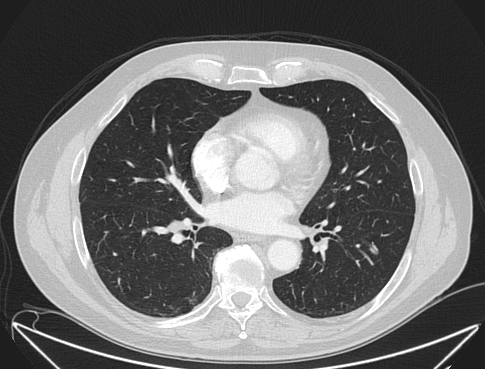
Thoracic CT with intravenous contrast, five axial slices from top to bottom, lung window (level -450, width 1500 HU).
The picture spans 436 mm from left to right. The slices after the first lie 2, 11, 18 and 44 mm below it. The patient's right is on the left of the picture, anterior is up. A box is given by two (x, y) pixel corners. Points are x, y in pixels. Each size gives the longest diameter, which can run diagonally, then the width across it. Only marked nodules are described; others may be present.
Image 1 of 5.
There is a nodule in the left lung, surrounded by aerated lung, measuring about 13 x 9 mm. It lies within (370, 242)-(379, 255).
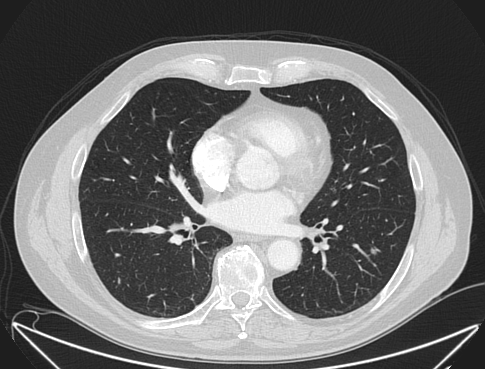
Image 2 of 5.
A nodule is seen in the left lung; it measures about 8 x 5 mm on this slice. Position: (371, 248)-(377, 255).
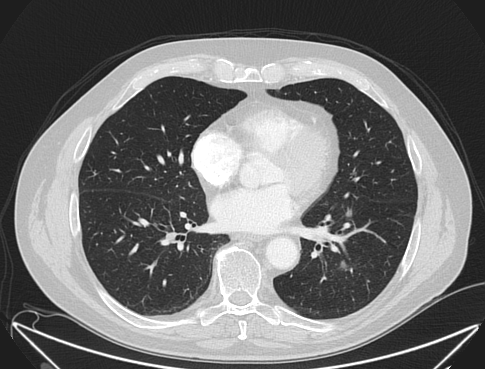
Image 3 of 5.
There are two pulmonary nodules on this slice. (1) 8 x 6 mm solid nodule in the lower zone of the left lung, posterior, within (341, 260)-(347, 268). (2) 9 x 7 mm solid nodule in the lower zone of the left lung, within (346, 208)-(352, 217).
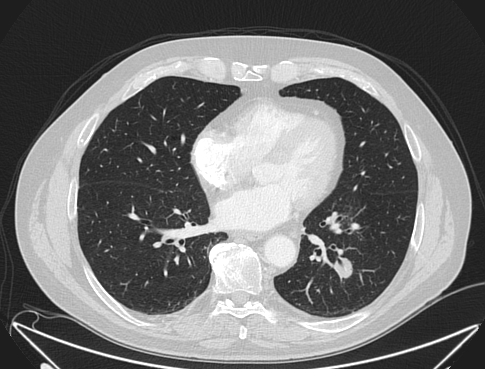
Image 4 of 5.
Solid nodule in the lower zone of the left lung, posteriorly, surrounded by aerated lung, about 21 x 17 mm. It is dense throughout, with no ground-glass part. Its bounding box is (334, 257)-(353, 278).
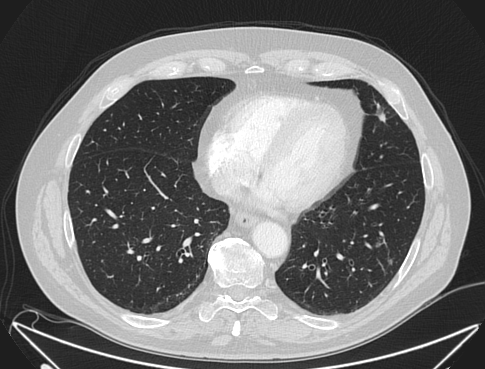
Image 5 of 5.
Nodule in the left lower lung, posterior, about 6 x 4 mm. Position: (390, 262).
IMPRESSION: Multiple pulmonary nodules in the left lung.